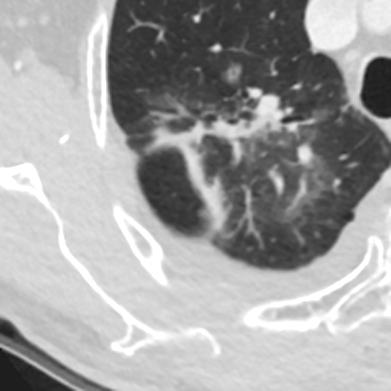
Thoracic CT, targeted axial slice, lung window.
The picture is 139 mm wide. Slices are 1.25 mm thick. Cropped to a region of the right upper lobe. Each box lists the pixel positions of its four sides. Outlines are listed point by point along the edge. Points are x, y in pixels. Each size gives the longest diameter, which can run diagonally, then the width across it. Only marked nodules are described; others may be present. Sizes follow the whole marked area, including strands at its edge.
This slice shows at least two lesions. (1) Irregular mass or group of merging nodules, 47 by 39 mm, in the right upper lobe, within left=150, top=115, right=279, bottom=224. (2) 6 mm pure ground-glass lung nodule in the right lung, away from the chest wall, outline (239, 68) (228, 72) (229, 81) (235, 83) (242, 73).